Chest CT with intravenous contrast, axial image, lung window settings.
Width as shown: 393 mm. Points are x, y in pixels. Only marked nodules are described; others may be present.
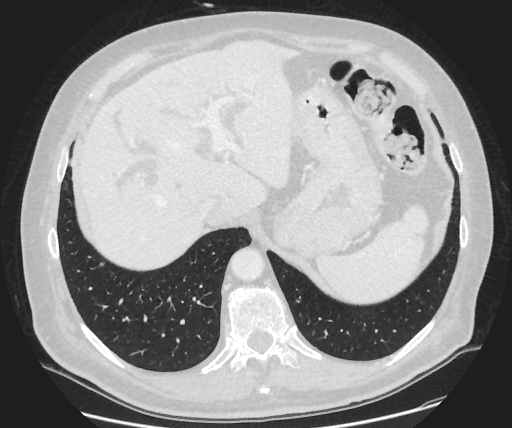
This slice shows a nodule of about 0.4 x 0.3 cm in the basal zone of the right lung. It lies at (102, 265).